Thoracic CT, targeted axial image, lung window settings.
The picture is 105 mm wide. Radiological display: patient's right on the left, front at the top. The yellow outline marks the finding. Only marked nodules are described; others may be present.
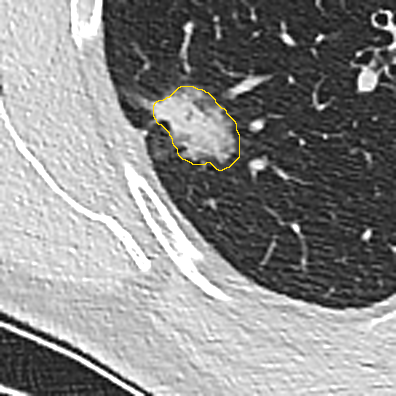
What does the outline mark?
Solid nodule in the lung, about 26 by 18 mm.